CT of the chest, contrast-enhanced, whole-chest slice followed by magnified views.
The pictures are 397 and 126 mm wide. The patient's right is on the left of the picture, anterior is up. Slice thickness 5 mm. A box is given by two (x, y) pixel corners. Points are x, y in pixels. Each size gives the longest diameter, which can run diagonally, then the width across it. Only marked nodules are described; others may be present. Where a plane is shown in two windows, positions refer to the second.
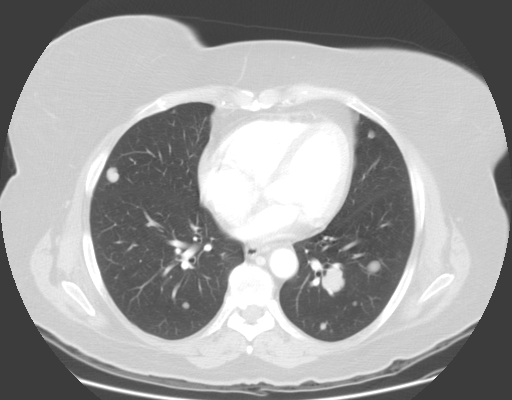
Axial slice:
This slice shows eight pulmonary nodules. (1) 1.2 x 1.0 cm solid nodule in the right lung, within (107, 167)-(119, 182). (2) Nodule, 0.6 x 0.6 cm, in the right lung, posterior, away from the chest wall, within (182, 302)-(189, 308). (3) 0.6 x 0.5 cm nodule in the left lung, posterior, peripheral, within (320, 324)-(326, 330). (4) 0.3 x 0.2 cm nodule in the left lung, posterior, subpleural, at (331, 330). (5) 2.1 x 1.8 cm solid nodule in the left lung, posterior, away from the chest wall, within (323, 267)-(344, 292). (6) Nodule, 0.5 x 0.4 cm, in the left lung, posterior, away from the chest wall, at (355, 302). (7) 0.8 x 0.6 cm nodule in the left lung, anterior, close to the pleura, within (368, 129)-(375, 138). (8) 1.1 x 0.9 cm nodule in the left lung, away from the chest wall, within (367, 262)-(380, 273).
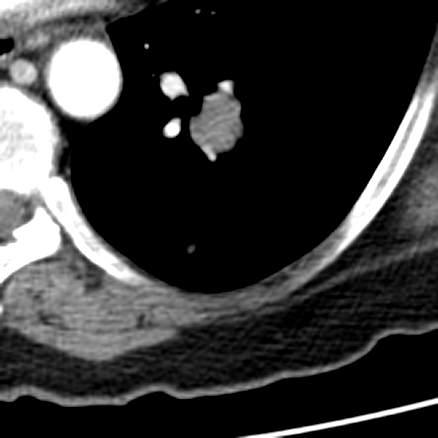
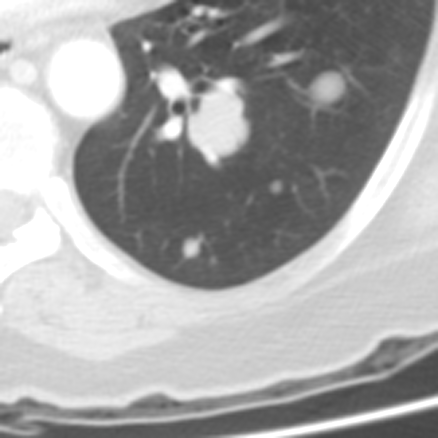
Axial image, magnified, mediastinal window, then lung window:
Five nodules are seen on this slice. (1) 0.6 x 0.5 cm nodule, close to the pleura, within (183, 242)-(201, 260). (2) Nodule, 0.3 x 0.2 cm, close to the pleura, at (214, 262). (3) Solid nodule, 2.1 x 1.8 cm, away from the chest wall, within (191, 89)-(249, 158). (4) 0.5 x 0.4 cm nodule, surrounded by aerated lung, within (271, 180)-(281, 195). (5) Nodule, 1.1 x 0.9 cm, away from the chest wall, within (309, 75)-(346, 106).
IMPRESSION: Multiple pulmonary nodules in both lungs.